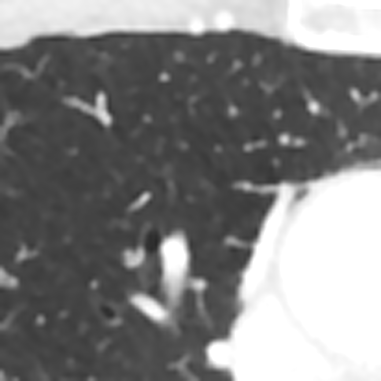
Chest CT, magnified transverse slice, lung window.
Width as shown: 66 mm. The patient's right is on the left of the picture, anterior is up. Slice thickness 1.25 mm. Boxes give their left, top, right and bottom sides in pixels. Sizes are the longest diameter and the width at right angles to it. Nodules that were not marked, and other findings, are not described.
On this image: Nodule in the lung, about 5 mm. It lies within left=126, top=252, right=149, bottom=269.